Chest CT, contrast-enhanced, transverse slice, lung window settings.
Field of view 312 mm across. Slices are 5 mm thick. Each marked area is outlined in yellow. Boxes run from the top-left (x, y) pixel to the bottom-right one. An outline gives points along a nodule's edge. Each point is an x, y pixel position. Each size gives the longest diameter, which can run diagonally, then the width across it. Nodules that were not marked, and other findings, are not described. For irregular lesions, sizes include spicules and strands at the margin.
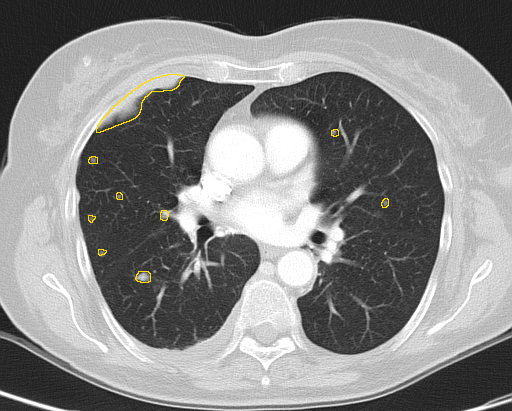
- Findings: This slice shows at least nine lesions. (1) 3 mm lung nodule in the right mid lung, close to the pleura, at (91, 218). (2) 5 mm lung nodule in the right mid lung, subpleural, within (89, 157) to (96, 162). (3) Lung nodule, 4 mm, in the mid zone of the right lung, within (99, 250) to (105, 254). (4) Lung nodule, 4 mm, in the mid zone of the right lung, surrounded by aerated lung, at (119, 196). (5) Band-like opacity, 62 by 14 mm, in the right lung, anteriorly, outline 183,76 168,75 153,79 143,84 112,109 98,126 97,131 134,117 138,113 140,102 145,95 151,90 171,89 178,84 179,80. (6) Lung nodule, 9 by 7 mm, in the right mid lung, posteriorly, surrounded by aerated lung, within (136, 272) to (149, 281). (7) 5 mm lung nodule in the right mid lung, within (161, 211) to (167, 219). (8) 4 mm lung nodule in the left mid zone, anteriorly, away from the chest wall, at (335, 132). (9) Lung nodule, 5 by 3 mm, in the left mid lung, away from the chest wall, at (385, 202).
- Impression: Multiple pulmonary lesions in both lungs, up to 62 mm here.